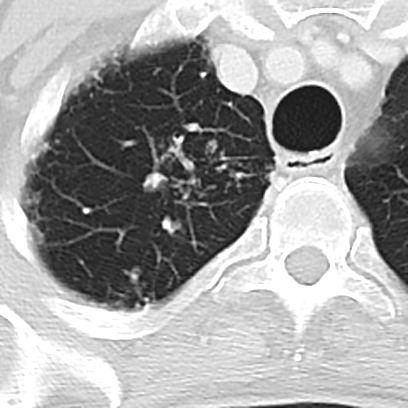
Chest CT, three enlarged axial slices from top to bottom, lung window settings.
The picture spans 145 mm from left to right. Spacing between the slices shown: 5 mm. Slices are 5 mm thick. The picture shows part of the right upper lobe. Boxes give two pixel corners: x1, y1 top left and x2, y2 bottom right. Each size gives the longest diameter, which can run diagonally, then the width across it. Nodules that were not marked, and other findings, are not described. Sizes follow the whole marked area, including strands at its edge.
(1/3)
At least three nodules are seen on this slice. (1) Nodule, 1.2 x 0.6 cm, in the right lung, subpleural, within x1=126 y1=266 x2=142 y2=298. (2) 1.0 x 0.7 cm lesion in the right upper lobe, within x1=144 y1=174 x2=169 y2=192. (3) Cluster of touching nodules or irregular nodule, 0.9 x 0.7 cm, in the right lung, surrounded by aerated lung, within x1=162 y1=215 x2=182 y2=238.
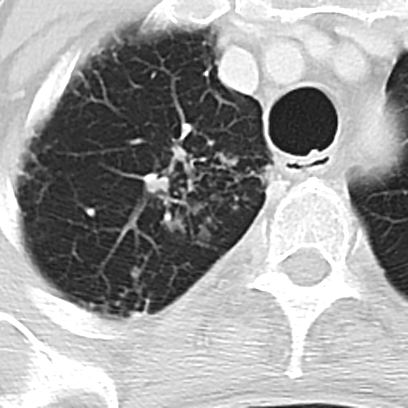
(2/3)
At least three nodules are seen on this slice. (1) Irregular nodule or cluster of touching nodules, 1.0 x 0.4 cm, in the right lung, within x1=130 y1=266 x2=141 y2=295. (2) 2.1 x 1.9 cm cluster of touching nodules or irregular nodule in the right upper lobe, within x1=148 y1=146 x2=196 y2=203. (3) Irregular nodule or cluster of touching nodules, 1.0 x 0.7 cm, in the right lung, away from the chest wall, within x1=162 y1=217 x2=185 y2=236.
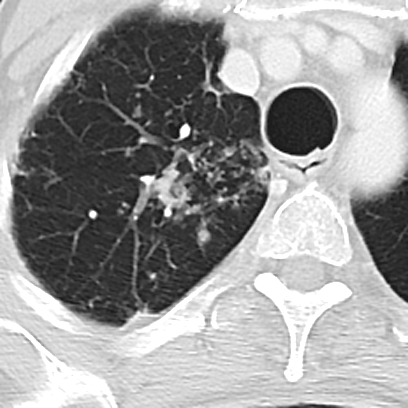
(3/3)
This slice shows at least three lesions. (1) 3.7 x 2.6 cm group of merging nodules or irregular mass in the right upper lobe, within x1=153 y1=144 x2=236 y2=245. (2) 0.6 x 0.4 cm nodule in the right lung, surrounded by aerated lung, within x1=209 y1=195 x2=226 y2=205. (3) 1.9 x 1.3 cm cluster of touching nodules or irregular nodule in the right upper lobe, within x1=232 y1=165 x2=270 y2=208.
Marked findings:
These slices show multiple lesions in the right lung.